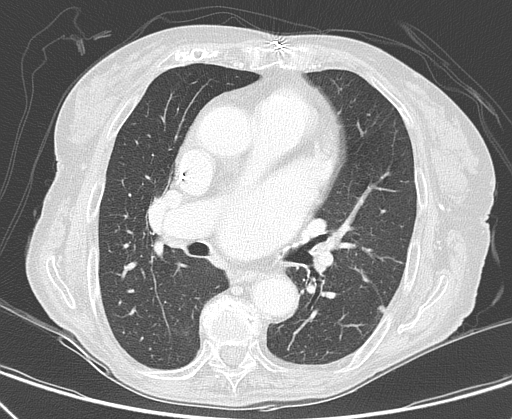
CT of the chest with intravenous contrast, axial image at the level of the middle lung zones, lung window.
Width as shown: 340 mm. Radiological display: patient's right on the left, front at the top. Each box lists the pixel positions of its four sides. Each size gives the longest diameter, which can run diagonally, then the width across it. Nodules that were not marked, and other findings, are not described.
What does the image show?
There is a solid lung nodule in the mid zone of the left lung, posterior, measuring about 0.6 x 0.5 cm.
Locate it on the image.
Its bounding box is left=378, top=306, right=385, bottom=314.